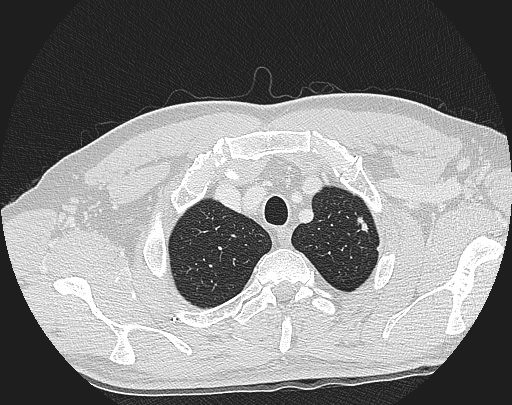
Thoracic CT, series of seven axial images, cranial to caudal, lung window settings.
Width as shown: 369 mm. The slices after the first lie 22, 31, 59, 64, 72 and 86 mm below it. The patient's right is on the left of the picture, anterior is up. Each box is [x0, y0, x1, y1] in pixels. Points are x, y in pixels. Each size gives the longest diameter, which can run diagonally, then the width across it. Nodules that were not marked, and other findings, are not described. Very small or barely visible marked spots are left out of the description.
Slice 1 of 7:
A cluster of touching nodules or irregular nodule is seen in the left apical lung, subpleural; it measures about 1.1 x 0.5 cm on this slice. It lies about 5 mm from the chest wall pleura. Position: [358, 217, 368, 230].
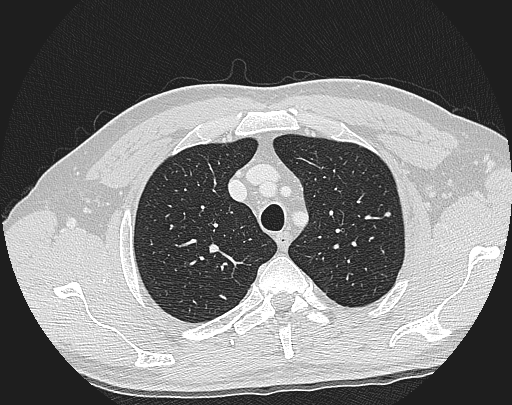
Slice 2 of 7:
There is a nodule in the left upper lung, peripheral, measuring about 0.5 x 0.4 cm. Location on the image: [385, 212, 391, 217].
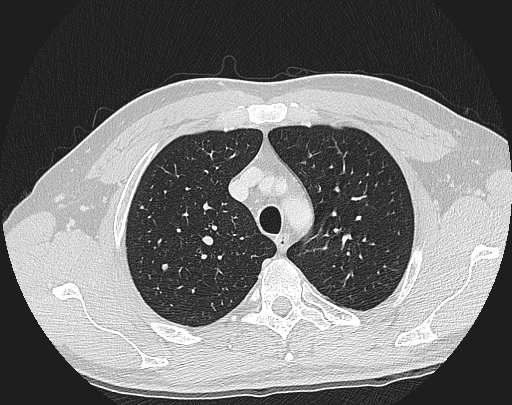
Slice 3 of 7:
There is a nodule in the upper zone of the right lung, away from the chest wall, measuring about 0.6 x 0.4 cm. It lies within [162, 264, 168, 270].
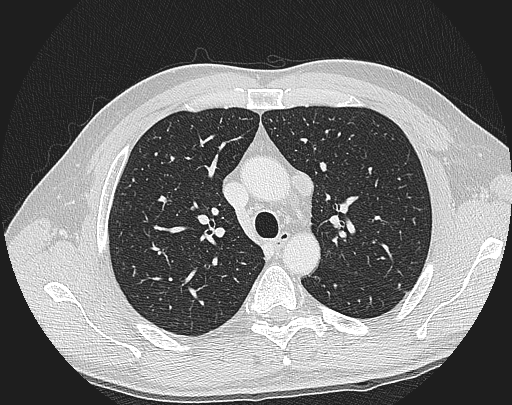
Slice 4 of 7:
Two nodules are seen on this slice. (1) 0.3 x 0.3 cm nodule in the upper zone of the right lung, subpleural, at (133, 180). (2) Nodule, 0.3 x 0.2 cm, in the right upper lung, anteriorly, surrounded by aerated lung, at (172, 157).
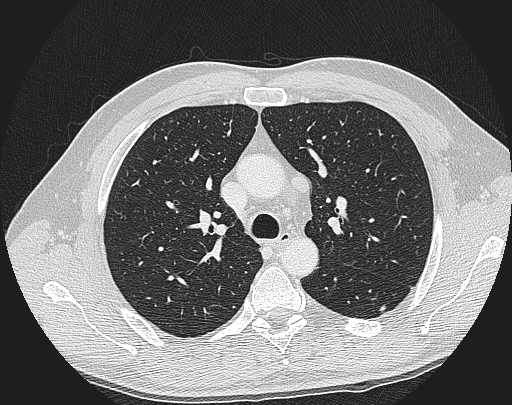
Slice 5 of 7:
Nodule in the left upper lung, posteriorly, abutting the pleura, about 0.5 x 0.4 cm. It lies within [380, 305, 386, 311].
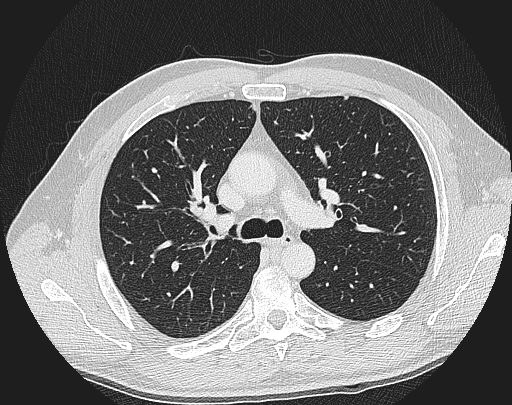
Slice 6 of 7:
A nodule is seen in the right lung, surrounded by aerated lung; it measures about 0.3 x 0.3 cm on this slice. Location on the image: (144, 201).
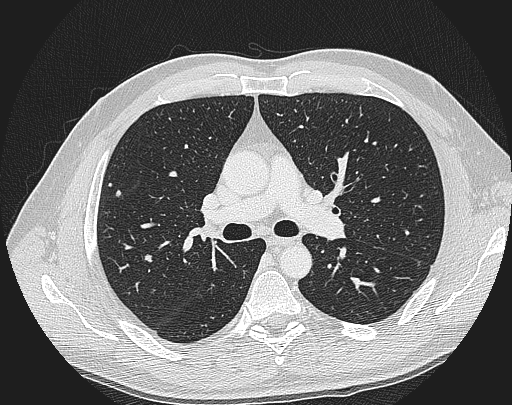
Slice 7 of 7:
Two nodules are seen on this slice. (1) Nodule, 0.4 x 0.3 cm, in the right mid lung, subpleural, at (110, 185). (2) 0.5 x 0.4 cm nodule in the right mid lung, at (118, 193).
Summary: Multiple pulmonary nodules in both lungs.